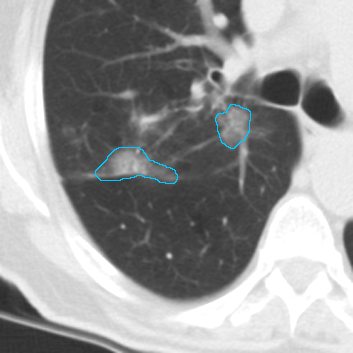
Chest CT, magnified axial image, lung window (level -550, width 1400 HU).
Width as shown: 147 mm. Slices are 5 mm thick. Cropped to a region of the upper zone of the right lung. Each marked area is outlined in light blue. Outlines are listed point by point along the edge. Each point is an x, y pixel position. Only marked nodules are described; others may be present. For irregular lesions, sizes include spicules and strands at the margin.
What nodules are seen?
This slice shows at least two lesions. (1) 33 by 14 mm group of merging nodules or irregular mass in the right upper zone, outline (97, 171) (101, 178) (119, 178) (136, 173) (155, 176) (166, 181) (173, 181) (175, 178) (173, 171) (149, 162) (138, 149) (115, 151). (2) 17 by 13 mm nodule in the right lung, away from the chest wall, outline (231, 106) (229, 111) (219, 115) (217, 120) (223, 141) (233, 146) (243, 138) (247, 130) (248, 112).